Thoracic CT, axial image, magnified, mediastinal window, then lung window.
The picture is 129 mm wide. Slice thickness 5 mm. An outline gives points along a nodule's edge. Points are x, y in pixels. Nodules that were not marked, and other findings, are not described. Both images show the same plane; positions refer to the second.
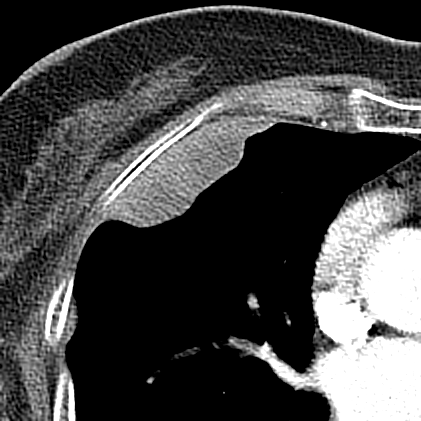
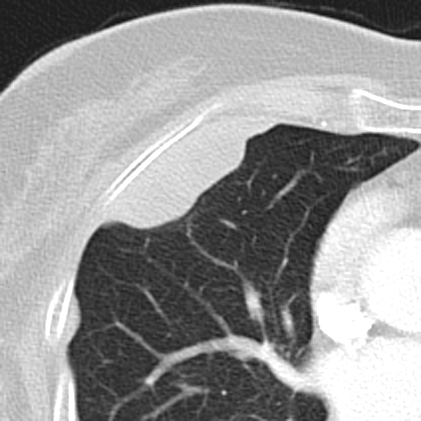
Elongated, band-like lesion in the lung, abutting the pleura, about 61 by 20 mm. It is dense throughout, with no ground-glass part. It is of soft-tissue attenuation, about 40 HU. Its outline runs through 270,125 227,125 185,141 157,161 108,212 101,226 126,227 143,233 166,227 182,216 203,190 232,175 241,166 243,146 263,134.